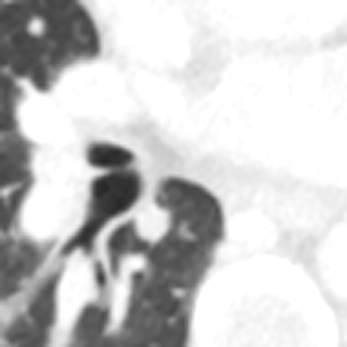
Chest CT, targeted transverse slice, lung window.
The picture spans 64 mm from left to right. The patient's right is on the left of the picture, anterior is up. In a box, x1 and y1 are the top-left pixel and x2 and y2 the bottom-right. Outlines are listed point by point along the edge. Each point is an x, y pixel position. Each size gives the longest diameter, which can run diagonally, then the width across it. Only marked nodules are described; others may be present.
Two nodules are seen on this slice. (1) Nodule, 4 mm, within x1=29 y1=18 x2=46 y2=39. (2) Solid nodule, 7 mm, abutting the mediastinal or hilar structures, outline 151,205 135,227 144,240 157,244 170,232 171,215.